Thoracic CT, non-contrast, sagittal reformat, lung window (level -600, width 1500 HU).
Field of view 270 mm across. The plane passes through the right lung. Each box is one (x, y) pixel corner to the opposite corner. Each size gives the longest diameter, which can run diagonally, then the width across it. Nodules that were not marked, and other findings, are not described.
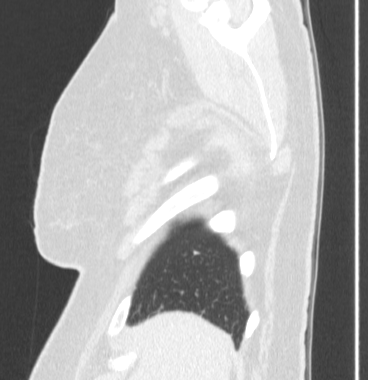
- Findings: Pulmonary nodule in the right lower zone, about 6 x 4 mm.
- Position: It lies within (194, 250) to (200, 255).
- Impression: Pulmonary nodule in the right lower zone, 6 mm.